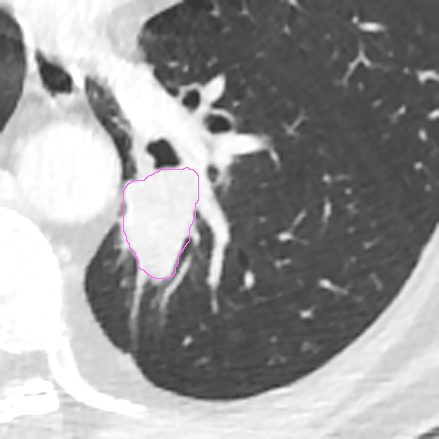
Thoracic CT, transverse slice, magnified, lung window (level -600, width 1500 HU).
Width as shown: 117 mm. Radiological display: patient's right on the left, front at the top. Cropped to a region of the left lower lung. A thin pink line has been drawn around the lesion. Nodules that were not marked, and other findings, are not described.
FINDINGS: Solid mass in the left lower lung, about 30 x 20 mm. It is of uniform soft-tissue density and hides the vessels within it.